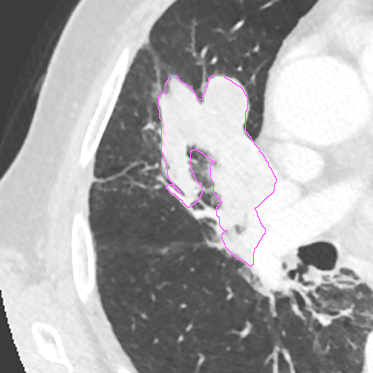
CT of the lungs, axial image, magnified, lung window.
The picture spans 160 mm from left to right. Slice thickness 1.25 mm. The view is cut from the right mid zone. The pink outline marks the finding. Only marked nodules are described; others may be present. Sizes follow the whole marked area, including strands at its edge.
On this image: Solid mass in the right mid zone, about 88 x 46 mm.